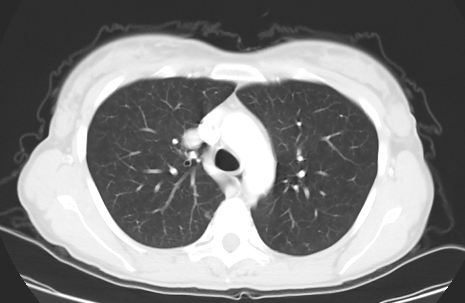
Thoracic CT with intravenous contrast, axial slice, lung window.
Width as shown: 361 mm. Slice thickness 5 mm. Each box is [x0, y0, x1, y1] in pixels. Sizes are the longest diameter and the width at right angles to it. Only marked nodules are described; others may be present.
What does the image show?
This slice shows a rounded solid lung nodule of about 1.7 x 1.5 cm in the right upper lobe, abutting the mediastinal or hilar structures.
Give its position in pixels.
Location on the image: [183, 128, 201, 149].